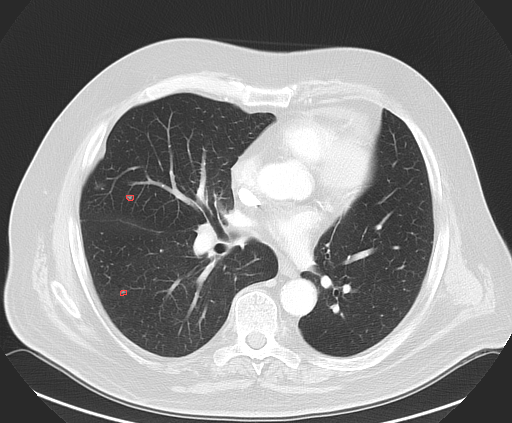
Thoracic CT, axial slice at the level of the middle lung zones, lung window (level -550, width 1400 HU).
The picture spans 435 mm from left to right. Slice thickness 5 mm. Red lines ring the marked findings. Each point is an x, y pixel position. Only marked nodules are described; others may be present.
This slice shows two pulmonary nodules. (1) 4 mm nodule in the mid zone of the right lung, posteriorly, surrounded by aerated lung, at (123, 292). (2) Nodule, 5 mm, in the right mid lung, surrounded by aerated lung, at (129, 197).